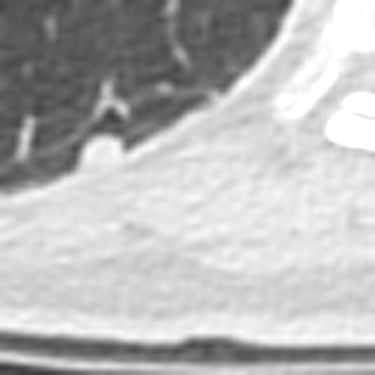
CT of the chest, enlarged axial slice, lung window.
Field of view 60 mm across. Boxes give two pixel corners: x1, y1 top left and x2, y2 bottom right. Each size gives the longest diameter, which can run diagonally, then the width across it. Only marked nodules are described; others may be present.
Findings: There is a solid nodule in the lung, measuring about 7 by 5 mm. It is dense throughout, with no ground-glass part. Location on the image: x1=84 y1=140 x2=125 y2=170.
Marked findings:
Solid nodule in the lung, 7 mm.